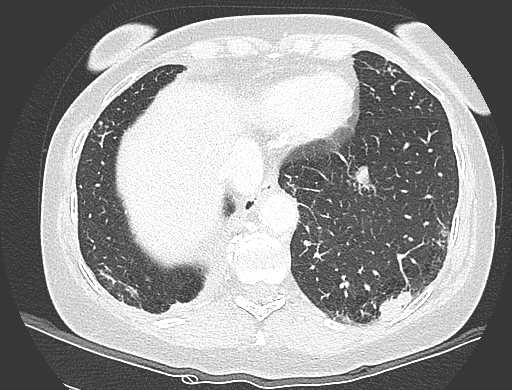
Chest CT, transverse slice, lung window.
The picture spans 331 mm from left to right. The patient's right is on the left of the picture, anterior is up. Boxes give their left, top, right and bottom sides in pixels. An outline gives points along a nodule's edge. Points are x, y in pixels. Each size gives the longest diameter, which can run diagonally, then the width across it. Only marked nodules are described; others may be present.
FINDINGS: This slice shows three pulmonary nodules. (1) Nodule, 3 mm, in the right basal zone, anteriorly, at (100, 123). (2) Nodule, 13 x 9 mm, in the basal zone of the left lung, away from the chest wall, within left=357, top=166, right=369, bottom=184. (3) 26 x 12 mm solid nodule in the left basal zone, posterior, abutting the pleura, outline (410, 292) (403, 292) (395, 300) (386, 301) (381, 305) (379, 309) (381, 319) (391, 320) (394, 318) (402, 308) (402, 305) (408, 303) (411, 300).
Summary: Three pulmonary nodules in both lungs, the largest 26 mm on this slice.